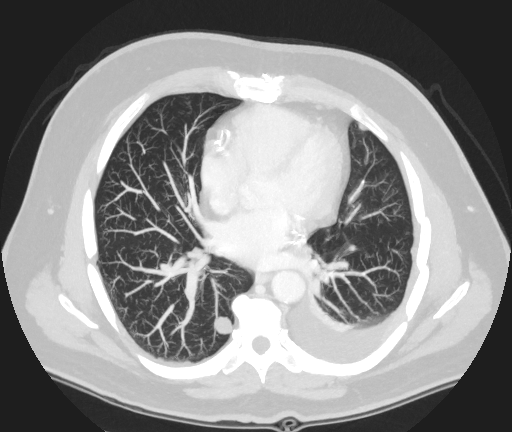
CT of the chest with intravenous contrast, axial MIP over 11 mm, lung window settings.
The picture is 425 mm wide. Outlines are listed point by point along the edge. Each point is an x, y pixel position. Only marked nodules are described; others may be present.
Description: Solid lung nodule in the right lung, posteriorly, about 18 by 16 mm. Outline: (217, 317) (214, 321) (214, 330) (217, 333) (223, 335) (231, 333) (232, 330) (231, 320) (227, 317) (222, 316).
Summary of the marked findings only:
18 mm solid lung nodule in the right lung.